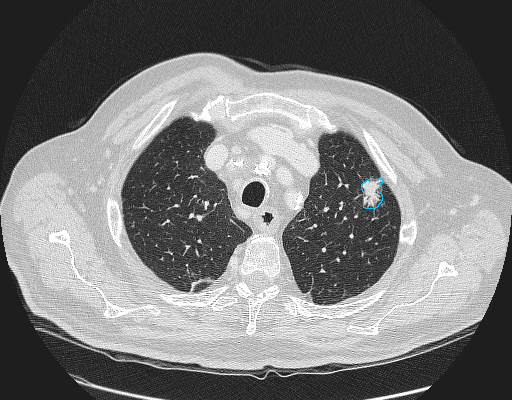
Thoracic CT with intravenous contrast, transverse slice, lung window settings.
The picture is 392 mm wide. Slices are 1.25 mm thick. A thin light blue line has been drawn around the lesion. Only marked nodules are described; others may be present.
FINDINGS: There is a solid nodule in the left lung, subpleural, measuring about 24 by 19 mm.
Impression: Solid nodule in the left lung, 24 mm.